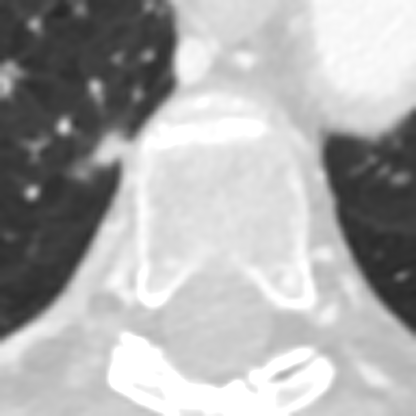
CT of the chest, magnified axial image, lung window (level -450, width 1500 HU).
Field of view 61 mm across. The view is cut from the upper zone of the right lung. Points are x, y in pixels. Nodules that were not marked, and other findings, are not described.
On this image: Nodule in the right upper zone, about 0.4 x 0.2 cm. It lies at (115, 152).